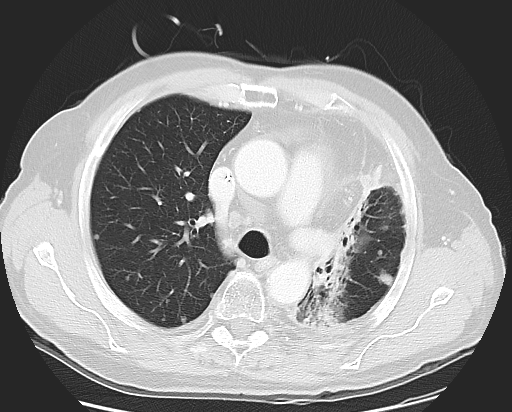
CT of the lungs, axial image, lung window (level -500, width 1500 HU).
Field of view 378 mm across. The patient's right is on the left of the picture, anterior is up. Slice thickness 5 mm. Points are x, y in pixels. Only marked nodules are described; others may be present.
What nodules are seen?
This slice shows four pulmonary nodules. (1) 0.6 x 0.5 cm nodule in the right upper lung, posteriorly, at (127, 278). (2) Nodule, 0.8 x 0.6 cm, in the upper zone of the right lung, posteriorly, at (161, 299). (3) Nodule, 0.6 x 0.5 cm, in the right upper zone, posteriorly, in contact with the chest wall pleura, at (183, 318). (4) Nodule, 1.1 x 1.0 cm, in the left lung, against the costal pleura, at (385, 280).